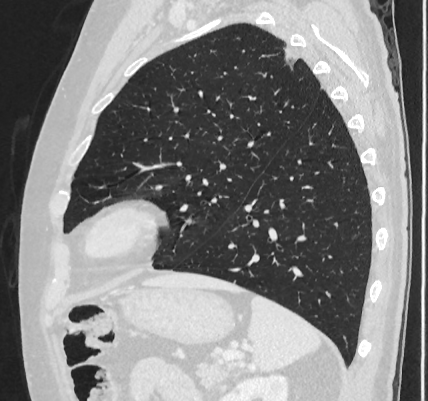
CT of the chest with intravenous contrast, sagittal reformat, lung window.
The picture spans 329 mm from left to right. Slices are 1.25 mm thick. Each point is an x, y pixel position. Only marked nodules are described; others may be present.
- Findings: There is an irregular nodule in the upper lung, posteriorly, measuring about 19 by 12 mm.
- Position: (291, 58).